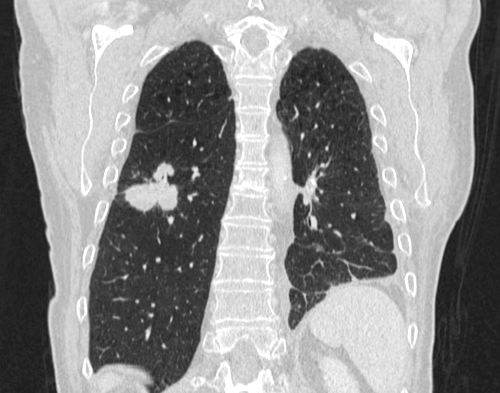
Thoracic CT with intravenous contrast, coronal reformatted image, lung window.
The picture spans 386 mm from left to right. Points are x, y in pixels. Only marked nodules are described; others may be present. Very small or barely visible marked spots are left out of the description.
This plane shows a solid mass of about 46 by 37 mm in the right mid lung. It lies at (158, 193).